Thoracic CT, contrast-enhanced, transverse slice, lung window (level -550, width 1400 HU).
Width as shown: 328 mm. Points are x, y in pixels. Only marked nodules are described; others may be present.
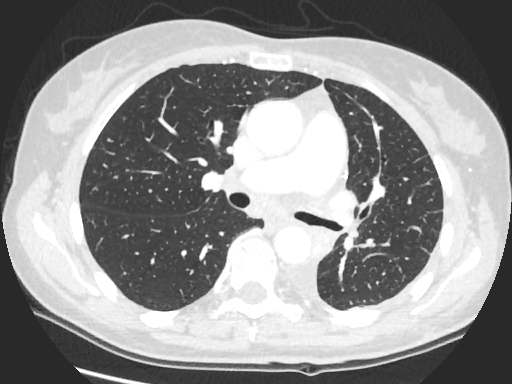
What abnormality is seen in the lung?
This slice shows a pulmonary nodule of about 4 mm in the mid zone of the right lung, surrounded by aerated lung.
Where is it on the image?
Location on the image: (150, 191).